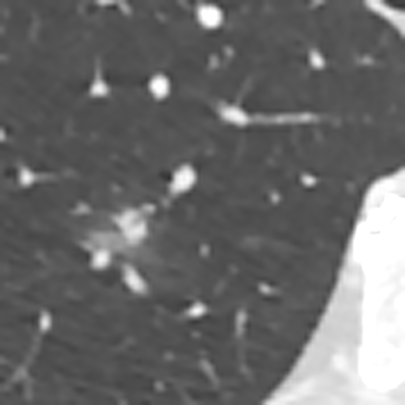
Chest CT, axial slice, magnified, lung window (level -600, width 1600 HU).
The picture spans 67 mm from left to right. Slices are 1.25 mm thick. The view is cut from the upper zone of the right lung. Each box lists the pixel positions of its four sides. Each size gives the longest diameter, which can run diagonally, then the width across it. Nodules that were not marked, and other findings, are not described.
Findings: This slice shows a part-solid nodule of about 14 x 8 mm in the right upper zone, away from the chest wall. It lies within left=82, top=205, right=158, bottom=261.
Conclusion: 14 mm part-solid nodule in the right upper lung.